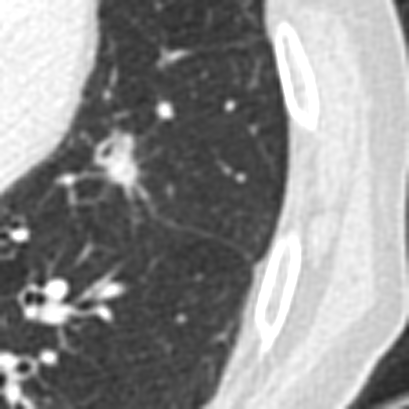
CT of the lungs, transverse slice, magnified, lung window.
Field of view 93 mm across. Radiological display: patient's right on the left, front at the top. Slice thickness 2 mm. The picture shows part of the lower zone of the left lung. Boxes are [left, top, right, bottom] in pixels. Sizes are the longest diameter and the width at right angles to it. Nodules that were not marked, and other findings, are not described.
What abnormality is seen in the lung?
There is a solid pulmonary nodule in the lower zone of the left lung, measuring about 0.7 x 0.7 cm.
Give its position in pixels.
It lies within [110, 157, 138, 185].